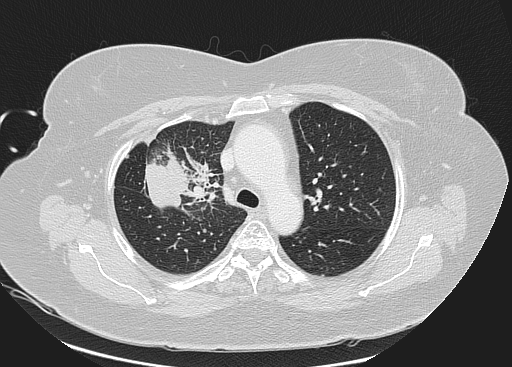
Thoracic CT, contrast-enhanced, transverse slice, lung window settings.
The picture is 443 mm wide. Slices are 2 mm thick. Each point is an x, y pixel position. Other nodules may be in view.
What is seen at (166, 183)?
Solid lung mass in the right lung, about 58 by 37 mm.
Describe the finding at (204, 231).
Lung nodule in the right upper zone, about 4 mm.
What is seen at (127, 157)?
Lung nodule in the right upper lung, anterior, in contact with the chest wall pleura, about 5 mm.